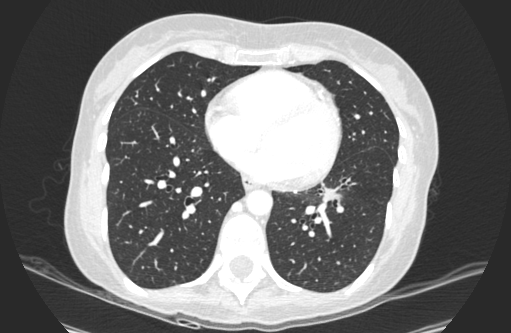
CT of the chest, six axial slices from top to bottom, lung window.
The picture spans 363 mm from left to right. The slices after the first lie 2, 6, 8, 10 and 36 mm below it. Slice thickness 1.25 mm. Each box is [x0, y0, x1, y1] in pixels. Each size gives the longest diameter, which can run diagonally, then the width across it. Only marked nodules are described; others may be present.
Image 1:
Solid nodule in the left lower lobe, about 1.3 x 1.0 cm. Location on the image: [323, 189, 341, 202].
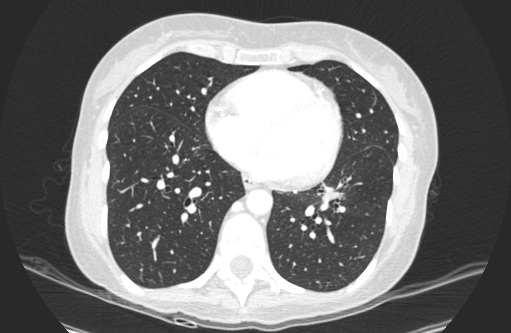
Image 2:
It measures about 1.2 x 0.9 cm on this slice. Location on the image: [323, 188, 339, 200].
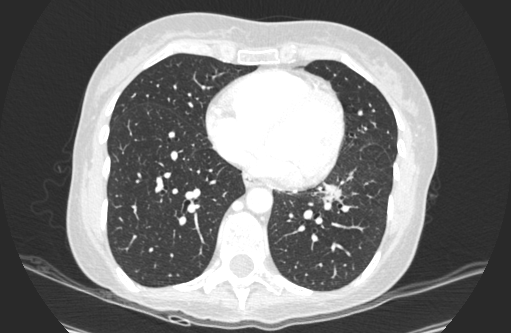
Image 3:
About 1.4 x 1.0 cm here. It is of uniform soft-tissue density and hides the vessels within it. Its bounding box is [326, 185, 341, 201].
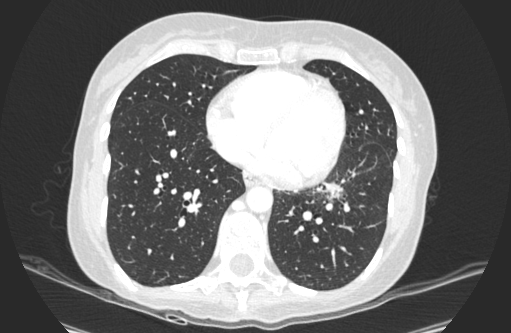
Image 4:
It measures about 1.3 x 0.8 cm on this slice. Position: [326, 184, 341, 196].
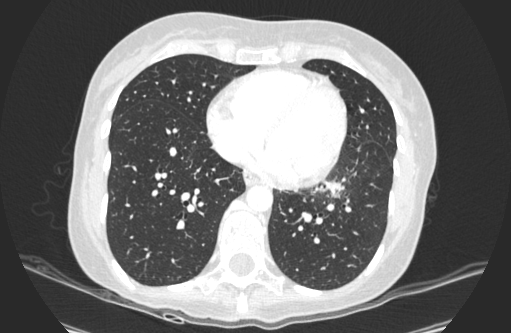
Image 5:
The nodule measures about 1.0 x 0.6 cm here. Its bounding box is [327, 183, 341, 190].
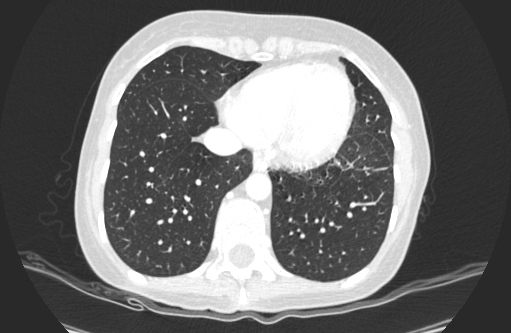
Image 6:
No nodule is marked on this slice.
Summary: Solid nodule in the left lower lobe, up to 1.4 cm on these images.